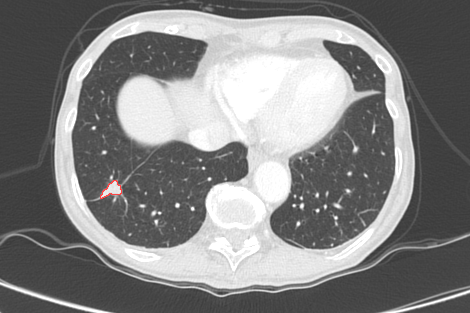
CT of the lungs, contrast-enhanced, axial slice, lung window (level -600, width 1600 HU).
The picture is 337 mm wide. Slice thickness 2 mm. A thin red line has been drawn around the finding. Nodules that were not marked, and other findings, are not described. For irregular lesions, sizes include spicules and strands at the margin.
- Findings: Solid nodule in the right lower lobe, posterior, about 16 by 10 mm.